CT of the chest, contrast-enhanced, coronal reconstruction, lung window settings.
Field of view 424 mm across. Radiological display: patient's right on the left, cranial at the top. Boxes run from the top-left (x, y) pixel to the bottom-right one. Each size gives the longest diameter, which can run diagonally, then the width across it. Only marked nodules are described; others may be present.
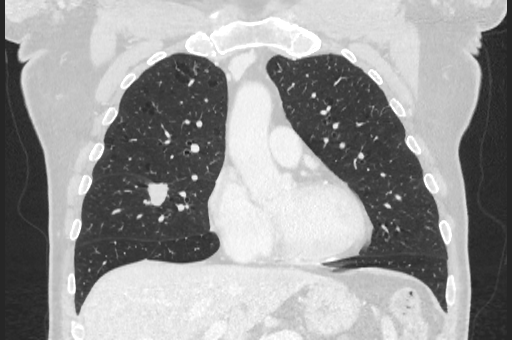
Solid nodule in the right lung, about 2.3 x 2.0 cm. Position: (147, 183) to (168, 206).